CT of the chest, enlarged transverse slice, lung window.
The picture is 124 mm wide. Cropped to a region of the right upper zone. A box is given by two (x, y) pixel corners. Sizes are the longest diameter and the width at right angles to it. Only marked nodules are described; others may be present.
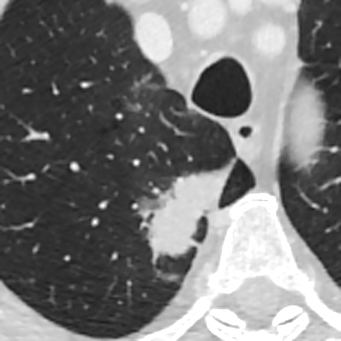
FINDINGS: This slice shows a solid mass of about 39 by 21 mm in the right upper lung. Position: (153, 173)-(229, 255).